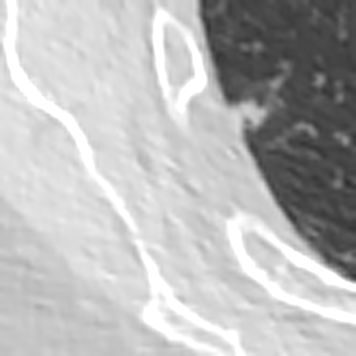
Chest CT, magnified transverse slice, lung window settings.
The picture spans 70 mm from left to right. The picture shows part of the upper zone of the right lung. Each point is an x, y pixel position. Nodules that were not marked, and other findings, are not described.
Nodule in the right upper lung, close to the pleura, about 5 mm. It lies at (252, 115).